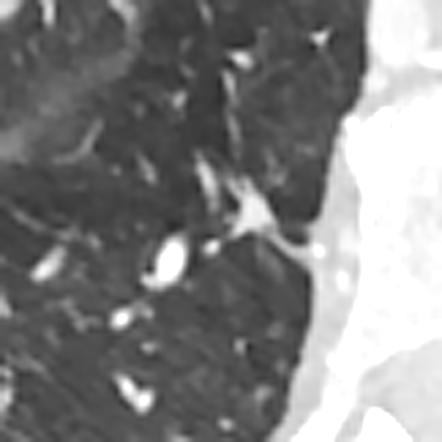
Thoracic CT, magnified transverse slice, lung window (level -550, width 1400 HU).
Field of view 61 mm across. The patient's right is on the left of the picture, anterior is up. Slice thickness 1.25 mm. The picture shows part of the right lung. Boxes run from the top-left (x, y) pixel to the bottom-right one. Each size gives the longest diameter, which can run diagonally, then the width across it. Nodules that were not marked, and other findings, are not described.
On this image: Solid nodule in the right lung, about 7 x 5 mm. It lies within (235, 191) to (277, 239).